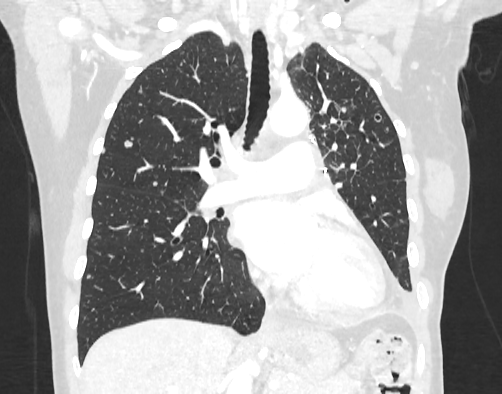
Thoracic CT, coronal reformatted image, lung window.
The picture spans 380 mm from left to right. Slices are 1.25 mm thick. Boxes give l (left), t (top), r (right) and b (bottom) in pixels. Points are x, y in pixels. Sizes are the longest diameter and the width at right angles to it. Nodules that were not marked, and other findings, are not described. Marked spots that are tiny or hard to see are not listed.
Findings: This plane shows at least four nodules. (1) Nodule, 0.4 x 0.4 cm, in the right lung, at (104, 150). (2) 1.0 x 0.7 cm cluster of touching nodules or irregular nodule in the right lung, within l=125, t=137, r=133, b=147. (3) Nodule, 0.3 x 0.3 cm, in the upper zone of the right lung, at (141, 92). (4) Nodule, 0.7 x 0.6 cm, in the upper zone of the left lung, within l=375, t=114, r=382, b=121.
Conclusion: Multiple pulmonary nodules in both lungs, up to 1.0 cm here.